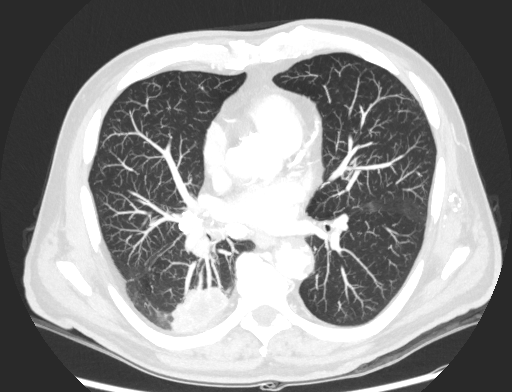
CT of the lungs, 8 mm axial MIP, lung window.
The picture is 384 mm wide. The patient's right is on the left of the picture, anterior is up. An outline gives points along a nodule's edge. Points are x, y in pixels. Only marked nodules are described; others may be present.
FINDINGS: There are two pulmonary lesions on this projection. (1) 4 mm lung nodule in the right mid zone, posteriorly, at (165, 316). (2) 54 x 35 mm solid lung mass in the mid zone of the right lung, posteriorly, outline 230,289 224,292 220,281 216,287 203,289 198,283 187,289 184,300 177,303 171,314 171,329 177,333 195,333 214,326 228,306.
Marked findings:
Two pulmonary lesions in the right lung, the largest 54 mm on this projection.